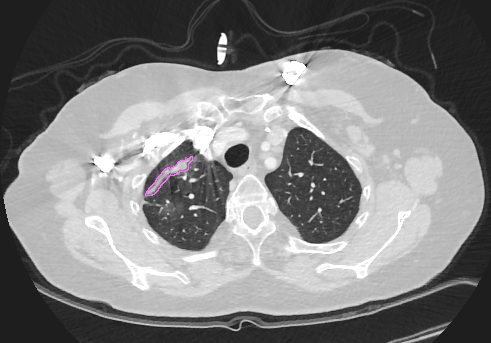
CT of the lungs with intravenous contrast, transverse slice, lung window (level -450, width 1500 HU).
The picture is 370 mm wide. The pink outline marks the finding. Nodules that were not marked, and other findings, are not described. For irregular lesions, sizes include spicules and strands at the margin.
- Findings: A band-like opacity is seen in the right upper lobe; it measures about 44 by 10 mm on this slice.